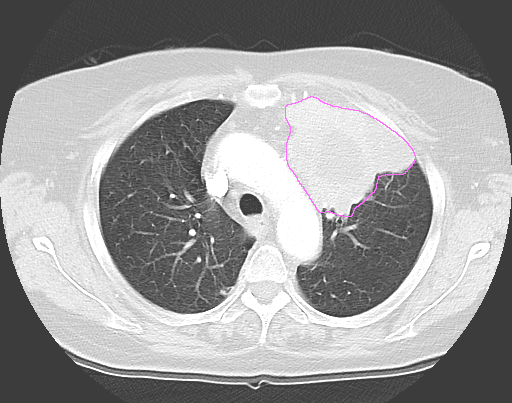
Chest CT, transverse slice, lung window (level -600, width 1600 HU).
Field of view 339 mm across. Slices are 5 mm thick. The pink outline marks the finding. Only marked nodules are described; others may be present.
This slice shows a solid mass of about 92 by 71 mm in the left lung, anteriorly.